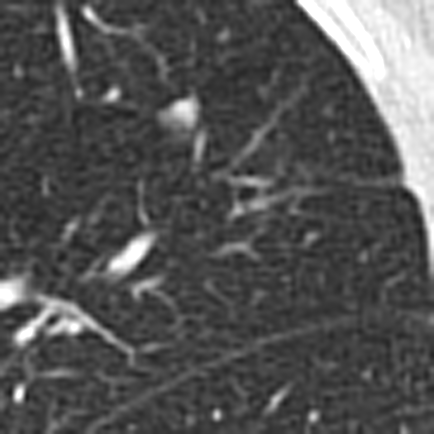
Thoracic CT, magnified axial slice, lung window (level -550, width 1400 HU).
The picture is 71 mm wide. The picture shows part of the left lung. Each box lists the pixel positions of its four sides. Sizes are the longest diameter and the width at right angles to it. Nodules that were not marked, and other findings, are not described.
FINDINGS: A subsolid nodule is seen in the left lung, away from the chest wall; it measures about 8 mm on this slice. It is mainly of ground-glass density. Position: left=158, top=91, right=204, bottom=133.
Conclusion: Left lung: subsolid nodule, 8 mm.